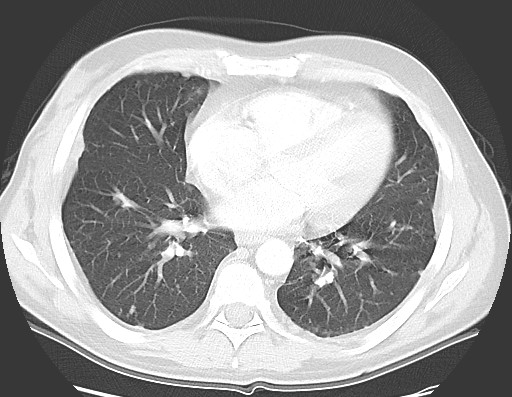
CT of the chest, contrast-enhanced, transverse slice at the level of the lower lung zones, lung window (level -600, width 1500 HU).
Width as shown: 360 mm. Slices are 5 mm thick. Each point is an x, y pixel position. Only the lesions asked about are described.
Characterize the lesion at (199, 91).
Nodule in the lower zone of the right lung, anteriorly, close to the pleura, about 5 mm.
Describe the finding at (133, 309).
Nodule in the lower zone of the right lung, posterior, close to the pleura, about 12 x 5 mm.
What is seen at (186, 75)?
Nodule in the right lower lung, anterior, against the costal pleura, about 6 x 4 mm.